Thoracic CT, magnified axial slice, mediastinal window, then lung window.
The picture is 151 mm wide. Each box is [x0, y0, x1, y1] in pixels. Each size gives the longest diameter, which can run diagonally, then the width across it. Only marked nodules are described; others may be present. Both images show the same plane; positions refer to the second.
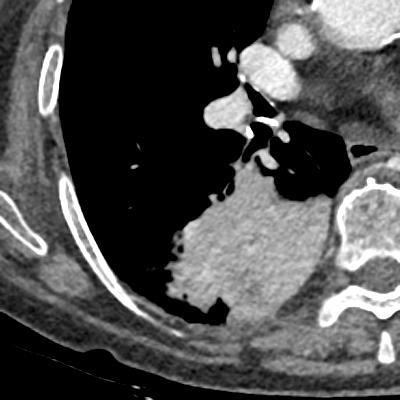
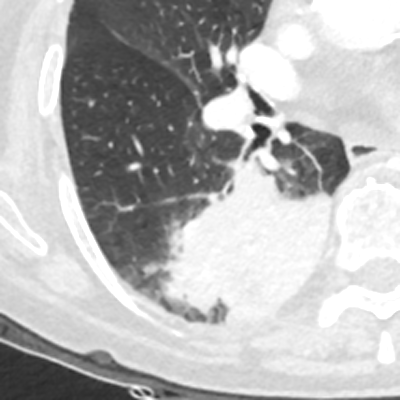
{"findings": "Solid mass in the lung, about 73 x 60 mm.", "appearance": "It is of uniform soft-tissue density and hides the vessels within it. It is of soft-tissue attenuation, about 100 HU.", "position": "[165, 157, 334, 328].", "impression": "73 mm solid mass in the lung."}